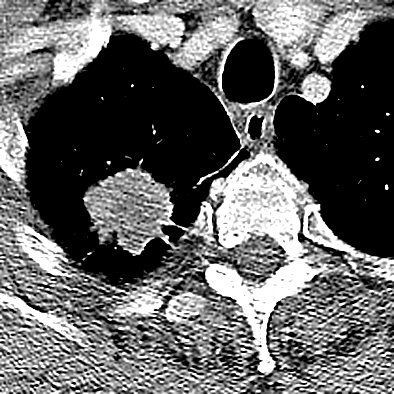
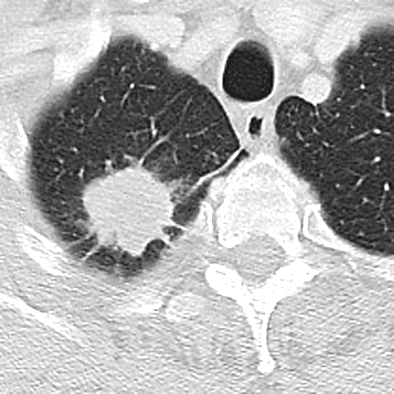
CT of the lungs, magnified transverse slice, shown in a soft-tissue window and a lung window.
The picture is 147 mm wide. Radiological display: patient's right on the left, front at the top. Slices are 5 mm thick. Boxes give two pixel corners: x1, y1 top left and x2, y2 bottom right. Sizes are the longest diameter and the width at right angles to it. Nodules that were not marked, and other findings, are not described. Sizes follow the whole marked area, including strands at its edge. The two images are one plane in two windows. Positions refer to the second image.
Findings: A lobulated or irregular solid mass is seen in the lung; it measures about 54 by 37 mm on this slice. On the soft-tissue window it remains visible, about 60 HU. Location on the image: x1=66 y1=160 x2=193 y2=263.
Summary: 54 mm solid mass in the lung.